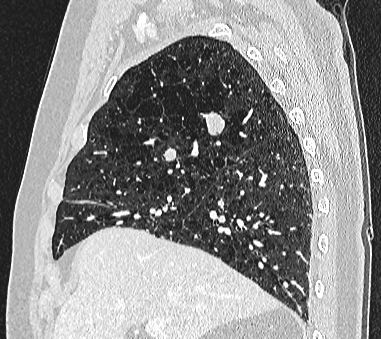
CT of the lungs with intravenous contrast, sagittal reformatted image, lung window.
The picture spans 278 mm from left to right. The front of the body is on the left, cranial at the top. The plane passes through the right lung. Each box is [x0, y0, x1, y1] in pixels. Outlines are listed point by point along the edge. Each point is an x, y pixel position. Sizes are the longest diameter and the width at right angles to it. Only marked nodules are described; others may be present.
Two nodules are seen on this plane. (1) Solid pulmonary nodule, 1.0 x 0.9 cm, in the mid zone of the right lung, within [164, 151, 176, 162]. (2) 1.7 x 1.4 cm solid pulmonary nodule in the right upper lobe, outline 209,113 209,115 206,117 208,131 211,134 218,134 224,129 225,127 224,122 221,116 218,115 217,113.